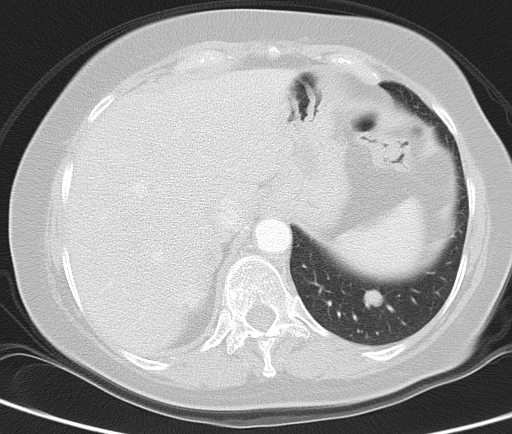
CT of the chest with intravenous contrast, whole-chest slice followed by magnified views.
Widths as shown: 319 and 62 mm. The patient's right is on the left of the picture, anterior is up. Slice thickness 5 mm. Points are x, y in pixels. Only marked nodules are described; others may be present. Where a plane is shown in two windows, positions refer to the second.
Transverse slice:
A solid lung nodule is seen in the left lower lobe, posteriorly; it measures about 14 x 12 mm on this slice. Position: (373, 298).
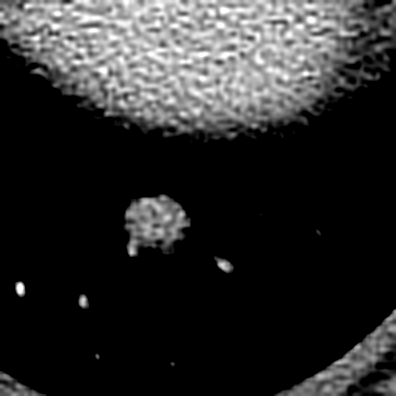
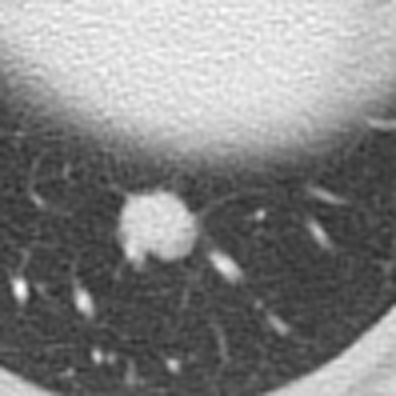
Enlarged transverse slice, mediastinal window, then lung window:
There is a solid lung nodule in the left lower lobe, measuring about 14 x 12 mm. It is dense throughout, with no ground-glass part.
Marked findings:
Solid lung nodule in the left lower lobe, up to 14 mm on these images.